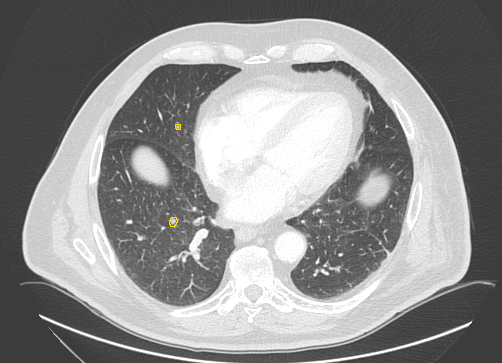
CT of the lungs, transverse slice, lung window (level -600, width 1600 HU).
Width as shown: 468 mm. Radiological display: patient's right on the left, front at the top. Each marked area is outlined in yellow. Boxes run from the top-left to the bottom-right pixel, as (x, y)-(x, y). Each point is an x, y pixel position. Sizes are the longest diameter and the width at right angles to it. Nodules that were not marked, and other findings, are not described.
FINDINGS: Two nodules are seen on this slice. (1) 8 x 6 mm nodule in the right lower lung, surrounded by aerated lung, within (170, 218)-(176, 225). (2) Nodule, 4 mm, in the right lower zone, anterior, away from the chest wall, at (177, 126).
Impression: Two pulmonary nodules in the right lung, the largest 8 mm on this slice.